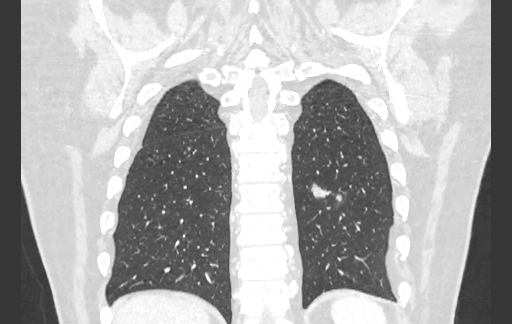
CT of the chest with intravenous contrast, coronal reformatted image, lung window settings.
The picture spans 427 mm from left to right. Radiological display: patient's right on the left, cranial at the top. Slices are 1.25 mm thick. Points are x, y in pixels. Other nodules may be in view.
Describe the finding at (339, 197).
Solid nodule in the left lower lung, about 0.5 x 0.5 cm.
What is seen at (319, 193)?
Solid nodule in the left lung, about 1.6 x 1.1 cm.